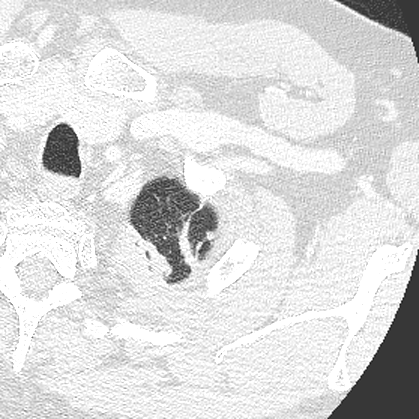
CT of the chest, axial slice, magnified, lung window (level -600, width 1500 HU).
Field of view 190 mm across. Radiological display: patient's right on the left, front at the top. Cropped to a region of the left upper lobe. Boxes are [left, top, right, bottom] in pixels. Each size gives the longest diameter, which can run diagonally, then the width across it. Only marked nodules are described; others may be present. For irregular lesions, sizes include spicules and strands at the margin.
A solid mass is seen in the left upper lobe; it measures about 45 x 36 mm on this slice. This slice passes near its upper edge. Position: [108, 223, 206, 296].